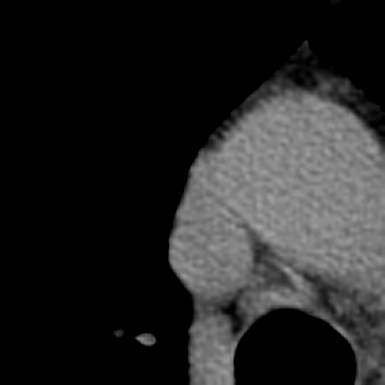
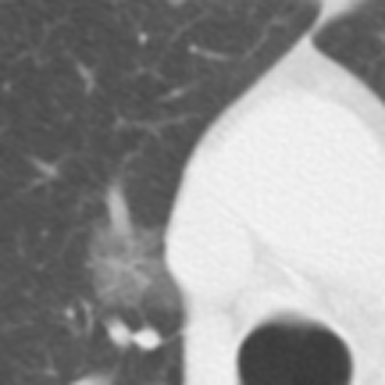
CT of the lungs, enlarged axial image, shown in a soft-tissue window and a lung window.
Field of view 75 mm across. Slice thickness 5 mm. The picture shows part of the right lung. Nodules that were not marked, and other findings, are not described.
A nodule is seen in the right lung; it measures about 21 by 18 mm on this slice.